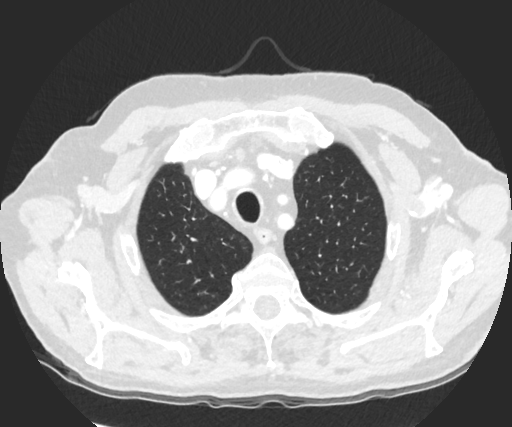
Chest CT with intravenous contrast, six axial slices from top to bottom, lung window.
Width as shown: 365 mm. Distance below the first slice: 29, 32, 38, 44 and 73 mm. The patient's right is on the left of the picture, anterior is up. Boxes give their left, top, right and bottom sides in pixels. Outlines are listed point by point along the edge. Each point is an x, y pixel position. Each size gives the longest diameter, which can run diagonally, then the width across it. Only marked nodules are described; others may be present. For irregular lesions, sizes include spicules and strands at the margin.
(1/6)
No marked nodule on this slice.
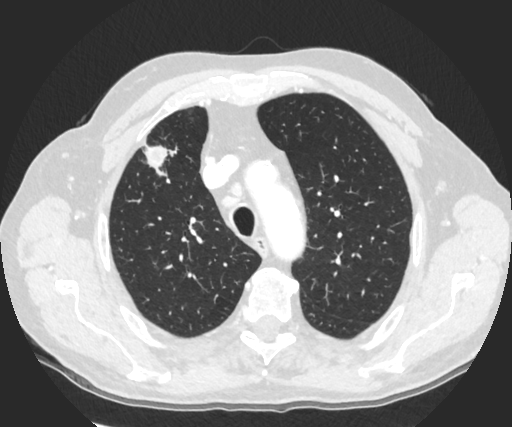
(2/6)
There is a solid mass in the right upper lobe, anteriorly, measuring about 1.6 x 1.6 cm. It is larger on the slices below. Its bounding box is left=145, top=147, right=166, bottom=167.
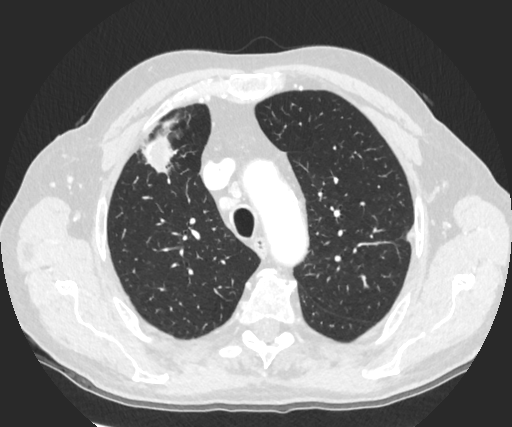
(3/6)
It measures about 2.5 x 2.0 cm on this slice. Location on the image: left=145, top=137, right=172, bottom=171.
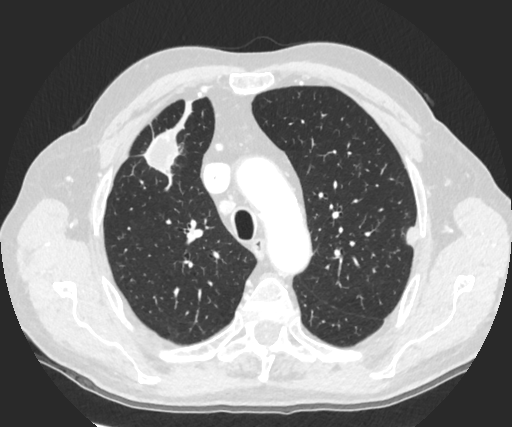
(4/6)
About 5.7 x 2.3 cm here. Its edge follows (192, 100) (186, 101) (185, 112) (179, 123) (173, 129) (153, 139) (144, 154) (150, 165) (167, 175) (171, 175) (169, 166) (178, 153) (174, 136) (183, 127).
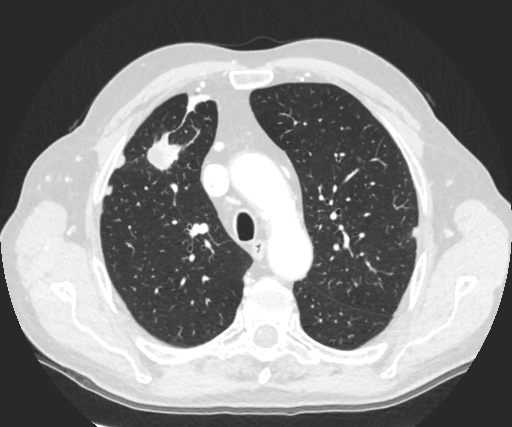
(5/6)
It measures about 2.6 x 2.2 cm on this slice. Location on the image: left=148, top=133, right=179, bottom=169.
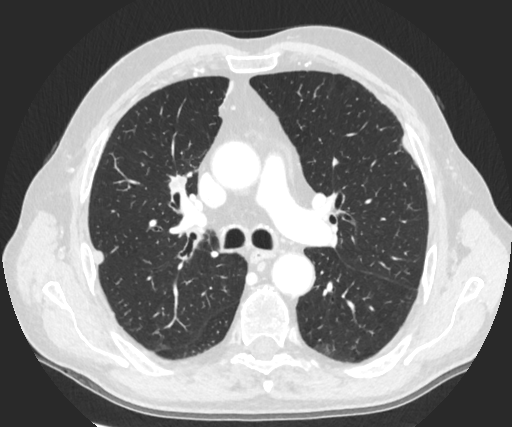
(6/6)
No nodule is recorded at this level.
IMPRESSION: Solid mass in the right upper lobe. It has a volume of about 8 mL and a craniocaudal extent of 25 mm.